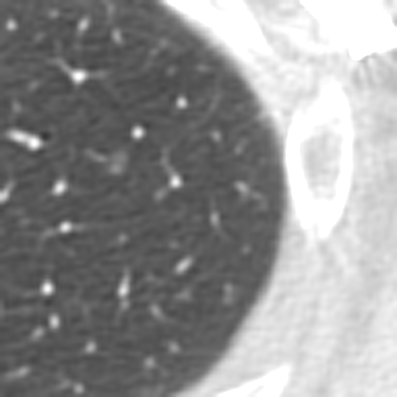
Chest CT, enlarged axial slice, lung window settings.
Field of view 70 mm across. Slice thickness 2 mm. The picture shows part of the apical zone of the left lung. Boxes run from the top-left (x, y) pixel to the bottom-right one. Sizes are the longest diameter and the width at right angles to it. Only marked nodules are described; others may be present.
Findings: This slice shows a nodule of about 0.4 x 0.3 cm in the apical zone of the left lung. Position: (112, 153) to (127, 175).